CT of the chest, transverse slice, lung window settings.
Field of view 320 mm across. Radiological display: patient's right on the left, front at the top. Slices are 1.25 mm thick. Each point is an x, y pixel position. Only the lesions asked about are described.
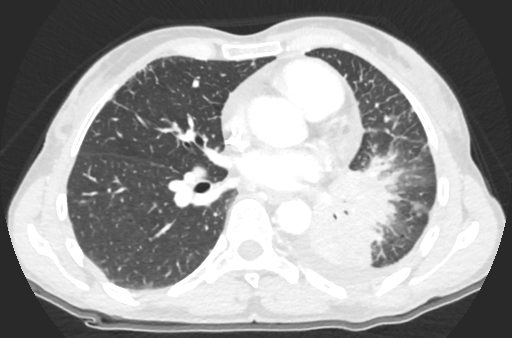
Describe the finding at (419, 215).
Nodule in the left lung, posteriorly, peripheral, about 0.4 x 0.3 cm.
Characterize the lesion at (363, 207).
Solid mass in the left lung, posteriorly, about 7.8 x 5.1 cm.
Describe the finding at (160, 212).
Nodule in the right lung, away from the chest wall, about 0.3 x 0.3 cm.